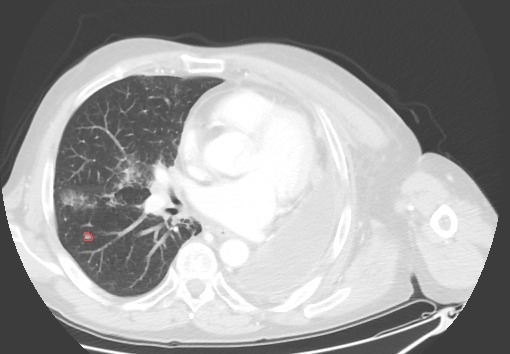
CT of the chest, contrast-enhanced, axial image, lung window settings.
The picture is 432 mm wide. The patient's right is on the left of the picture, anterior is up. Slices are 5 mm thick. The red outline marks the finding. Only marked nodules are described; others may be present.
On this image: This slice shows a lung nodule of about 6 mm in the right lung, posteriorly, surrounded by aerated lung.
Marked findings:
6 mm lung nodule in the right lung.